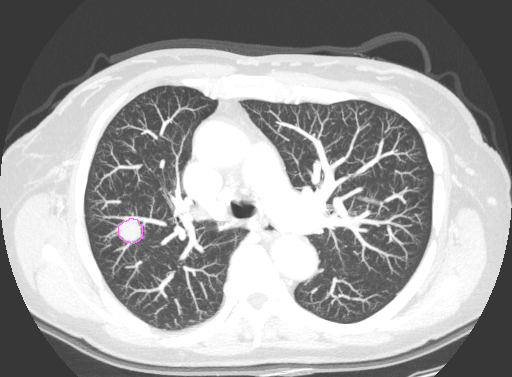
Thoracic CT, axial MIP over 12 mm, lung window (level -600, width 1500 HU).
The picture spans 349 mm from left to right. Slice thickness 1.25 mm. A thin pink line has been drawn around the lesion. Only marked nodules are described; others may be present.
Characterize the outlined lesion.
There is a solid nodule in the right lung, measuring about 17 x 16 mm.